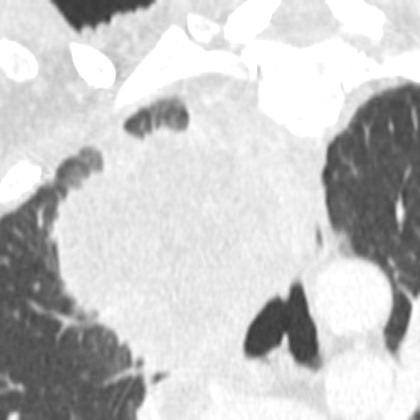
CT of the lungs, enlarged coronal reformatted image, lung window (level -600, width 1600 HU).
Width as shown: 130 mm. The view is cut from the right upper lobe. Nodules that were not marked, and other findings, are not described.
- Findings: Solid mass in the right upper lobe, about 84 x 78 mm.
- Impression: Right upper lobe: solid mass, 84 mm. A lung mass over 3 cm is treated as cancer until proven otherwise and usually needs PET/CT and tissue sampling.